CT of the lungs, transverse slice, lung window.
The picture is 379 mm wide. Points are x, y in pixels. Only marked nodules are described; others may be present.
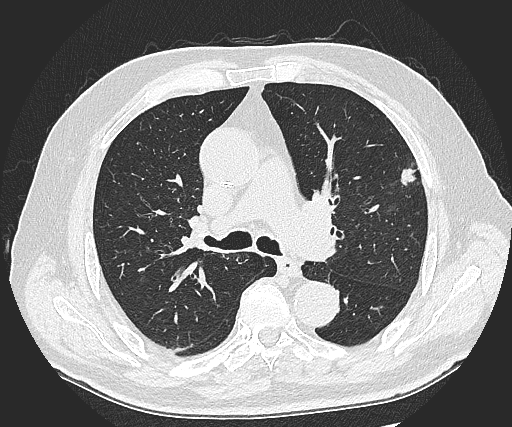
Solid nodule in the left lung, about 15 by 12 mm. It lies at (407, 177).